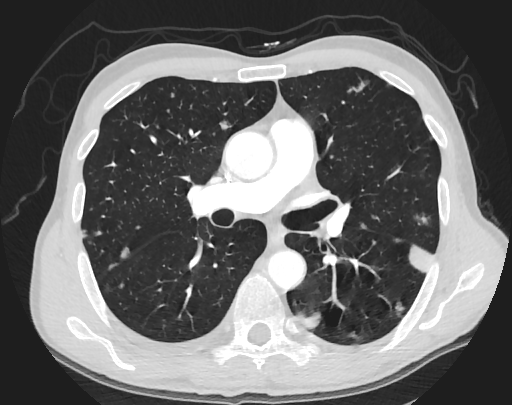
Thoracic CT, contrast-enhanced, axial image, lung window.
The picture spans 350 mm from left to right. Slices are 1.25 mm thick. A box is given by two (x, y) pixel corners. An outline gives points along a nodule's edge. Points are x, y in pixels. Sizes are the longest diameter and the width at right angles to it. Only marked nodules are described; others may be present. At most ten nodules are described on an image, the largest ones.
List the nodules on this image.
Numerous pulmonary nodules are seen on this slice. (1) Nodule, 10 by 4 mm, in the right mid lung, within (108, 262)-(120, 270). (2) 9 by 6 mm nodule in the right mid lung, away from the chest wall, within (120, 247)-(130, 259). (3) Nodule, 8 mm, in the mid zone of the right lung, anterior, within (219, 121)-(229, 130). (4) Solid nodule, 19 by 14 mm, in the left mid lung, posterior, outline (295, 315) (295, 319) (306, 328) (312, 329) (316, 327) (318, 324) (321, 313) (317, 311) (308, 315) (301, 311). (5) 6 mm nodule in the mid zone of the left lung, posterior, within (349, 331)-(356, 339). (6) Nodule, 7 by 4 mm, in the left mid lung, anteriorly, within (359, 80)-(365, 90). (7) 6 by 4 mm nodule in the mid zone of the left lung, within (361, 222)-(367, 229). (8) 11 by 8 mm nodule in the left mid zone, posteriorly, within (394, 301)-(405, 317). (9) Solid nodule, 22 by 18 mm, in the left mid lung, abutting the pleura, outline (412, 243) (409, 252) (409, 260) (415, 268) (421, 271) (425, 271) (428, 268) (434, 254). (10) Irregular nodule or cluster of touching nodules, 10 by 9 mm, in the left mid zone, outline (416, 217) (420, 219) (423, 224) (427, 225) (427, 221) (430, 218) (430, 216) (426, 216) (424, 213) (421, 217).